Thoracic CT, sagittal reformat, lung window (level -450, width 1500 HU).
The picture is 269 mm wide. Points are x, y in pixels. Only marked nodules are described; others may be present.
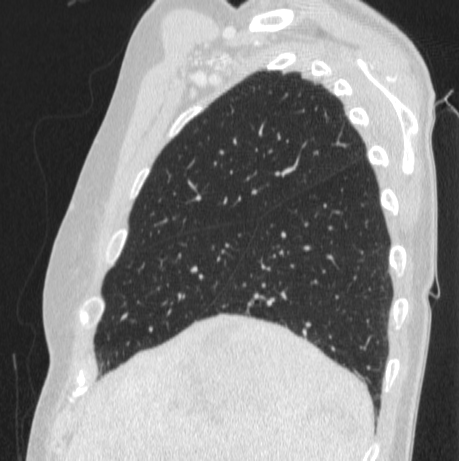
{"findings": "Nodule in the lower zone, anterior, about 6 by 3 mm.", "position": "It lies at (125, 315)."}